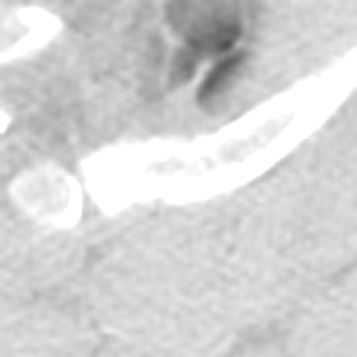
CT of the lungs, five magnified axial slices from top to bottom, lung window settings.
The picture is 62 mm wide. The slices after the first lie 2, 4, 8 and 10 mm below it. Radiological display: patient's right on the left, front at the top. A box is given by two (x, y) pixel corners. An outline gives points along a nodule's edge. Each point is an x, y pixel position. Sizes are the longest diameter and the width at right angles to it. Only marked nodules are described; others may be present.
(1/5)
A solid nodule is seen in the lung; it measures about 0.6 x 0.3 cm on this slice. This slice passes near its upper edge. Its edge follows (167, 100) (177, 107) (193, 107) (201, 97) (195, 90) (182, 89).
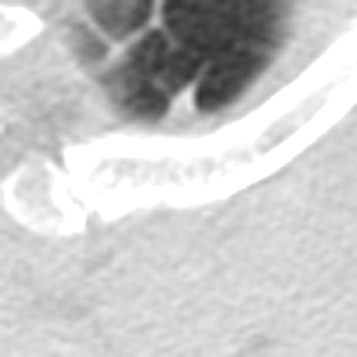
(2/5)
A solid nodule is seen in the lung; it measures about 0.8 x 0.5 cm on this slice. This slice passes near its upper edge. Location on the image: (164, 85)-(196, 121).
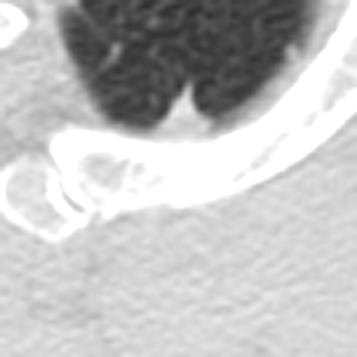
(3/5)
There is a solid nodule in the lung, measuring about 1.0 x 0.8 cm. Its outline runs through (215, 120) (192, 87) (179, 96) (157, 129) (209, 131).
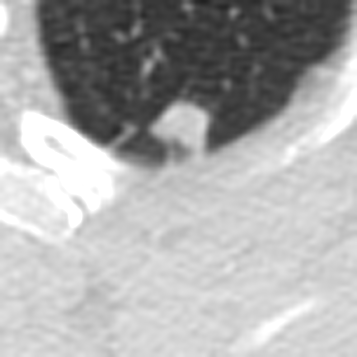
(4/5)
A solid nodule is seen in the lung, in contact with the chest wall pleura; it measures about 1.1 x 1.0 cm on this slice. It is dense throughout, with no ground-glass part. Its edge follows (164, 110) (151, 128) (152, 140) (186, 154) (200, 153) (210, 138) (210, 115) (192, 103).
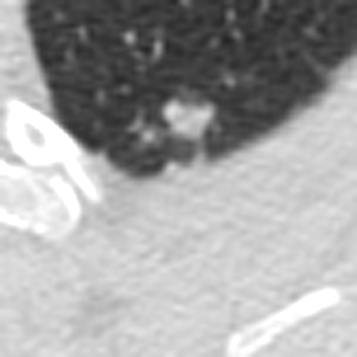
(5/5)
A solid nodule is seen in the lung; it measures about 0.9 x 0.8 cm on this slice. Outline: (166, 104) (165, 124) (183, 145) (195, 144) (215, 118) (213, 104).
Summary: Solid nodule in the lung. It measures 1.1 x 1.0 cm on its widest slice and 12 mm from top to bottom, volume about 540 mm³.